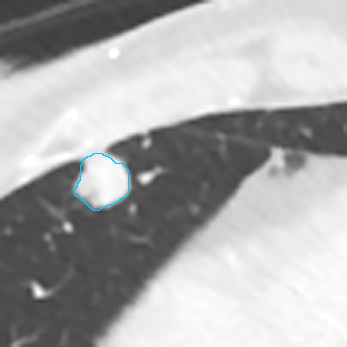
Chest CT, enlarged axial image, lung window settings.
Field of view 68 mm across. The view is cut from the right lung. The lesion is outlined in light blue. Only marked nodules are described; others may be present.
There is a solid pulmonary nodule in the right lung, abutting the pleura, measuring about 11 by 10 mm. It is dense throughout, with no ground-glass part.